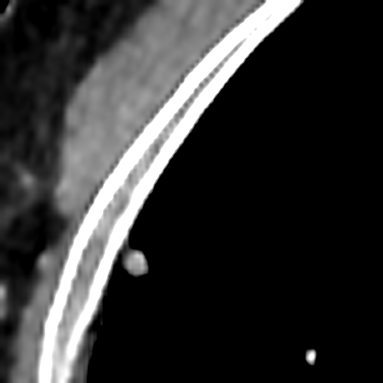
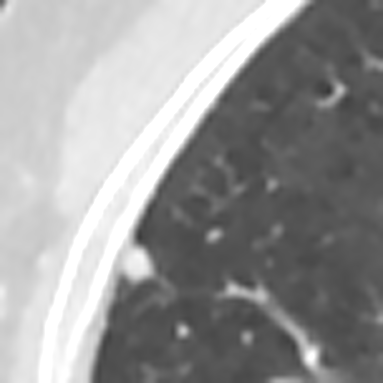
Chest CT, enlarged transverse slice, shown in a soft-tissue window and a lung window.
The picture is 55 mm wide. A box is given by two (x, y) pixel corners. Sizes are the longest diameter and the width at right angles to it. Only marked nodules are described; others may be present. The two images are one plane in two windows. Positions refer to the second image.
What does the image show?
There is a nodule in the lung, in contact with the chest wall pleura, measuring about 6 x 4 mm.
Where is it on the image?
Its bounding box is (126, 242)-(150, 281).